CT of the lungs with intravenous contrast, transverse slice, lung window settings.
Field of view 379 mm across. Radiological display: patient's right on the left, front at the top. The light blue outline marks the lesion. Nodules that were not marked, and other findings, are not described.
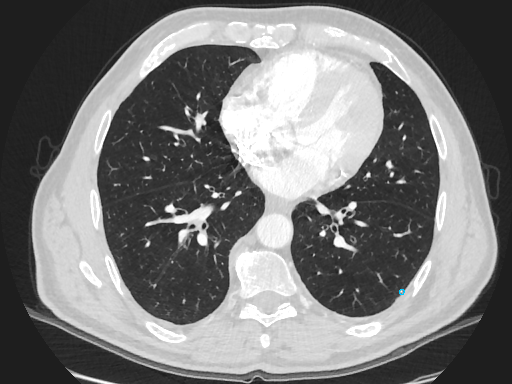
This slice shows a lung nodule of about 3 mm in the lower zone of the left lung, posteriorly, against the costal pleura.